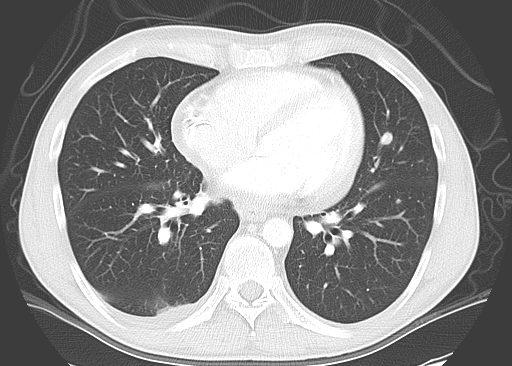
CT of the chest, four axial slices from top to bottom, lung window.
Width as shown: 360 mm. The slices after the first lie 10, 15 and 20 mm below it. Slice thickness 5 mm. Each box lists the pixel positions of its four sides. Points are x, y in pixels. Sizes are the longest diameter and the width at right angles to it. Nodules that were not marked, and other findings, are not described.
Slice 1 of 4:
Nodule in the left lung, away from the chest wall, about 0.4 x 0.4 cm. Location on the image: (399, 201).
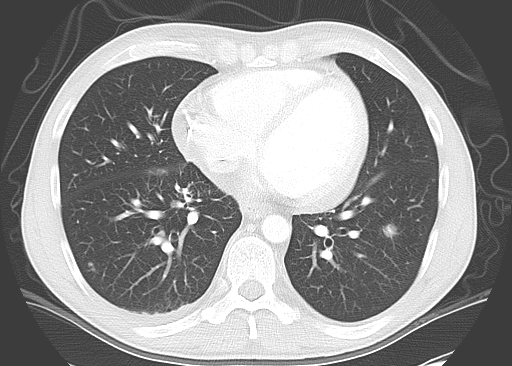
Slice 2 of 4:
There is a solid nodule in the left lung, surrounded by aerated lung, measuring about 1.1 x 0.9 cm. It lies within left=383, top=223, right=395, bottom=237.
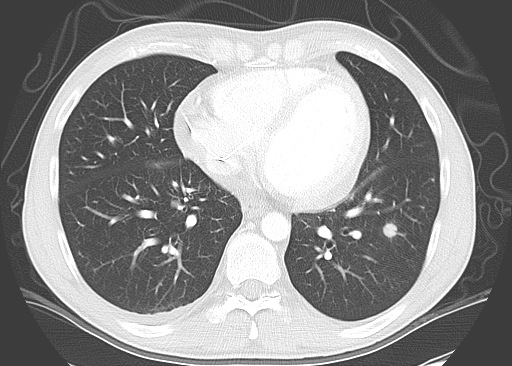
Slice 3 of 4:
Solid nodule in the left lung, surrounded by aerated lung, about 1.1 x 1.0 cm. It is of uniform soft-tissue density and hides the vessels within it. Location on the image: left=383, top=224, right=396, bottom=238.
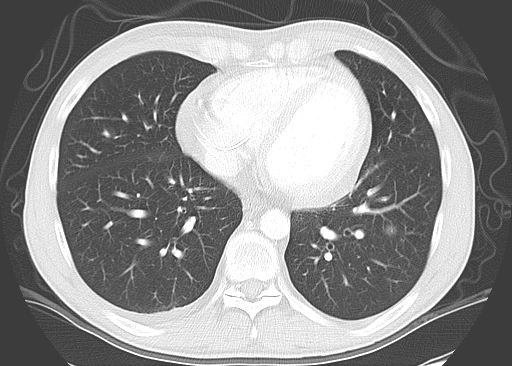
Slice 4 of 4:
This slice shows a solid nodule of about 0.8 x 0.7 cm in the left lung. Location on the image: left=387, top=226, right=396, bottom=236.
Summary: These slices show multiple nodules in the left lung.